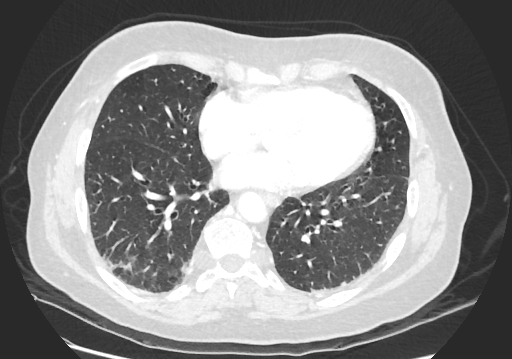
CT of the chest, contrast-enhanced, transverse slice, lung window.
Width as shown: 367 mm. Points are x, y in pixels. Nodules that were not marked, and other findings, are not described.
{"findings": "There is a nodule in the left lower zone, subpleural, measuring about 5 by 3 mm.", "position": "(398, 206)."}